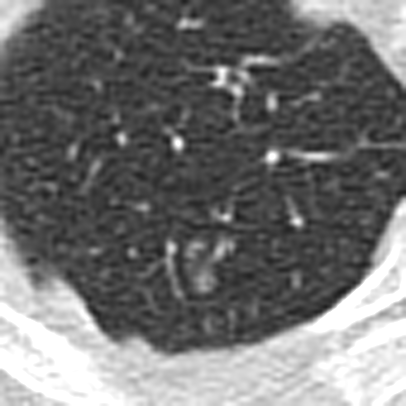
Thoracic CT, enlarged axial slice, lung window settings.
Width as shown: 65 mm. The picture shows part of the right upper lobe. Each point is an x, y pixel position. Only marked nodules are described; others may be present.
There is a nodule in the right upper lobe, measuring about 5 mm. Position: (207, 284).